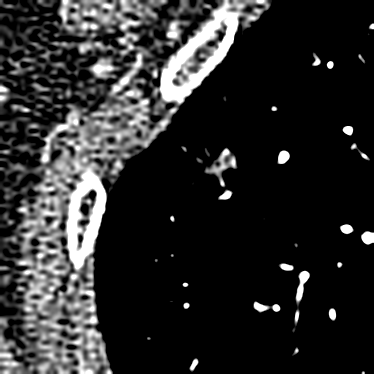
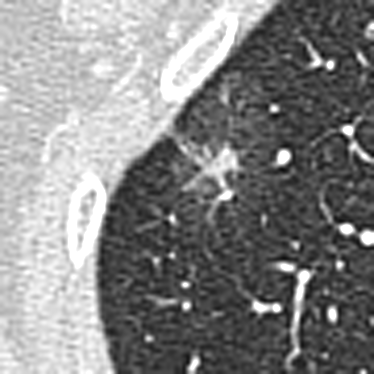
Thoracic CT, enlarged axial image, mediastinal window, then lung window.
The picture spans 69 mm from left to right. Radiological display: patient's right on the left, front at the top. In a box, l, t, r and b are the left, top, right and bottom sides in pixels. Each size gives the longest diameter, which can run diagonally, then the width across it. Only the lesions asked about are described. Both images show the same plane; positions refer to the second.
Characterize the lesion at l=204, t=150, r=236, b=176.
Solid nodule in the lung, close to the pleura, about 6 by 4 mm. It is of uniform soft-tissue density and hides the vessels within it. It lies about 9 mm from the chest wall pleura.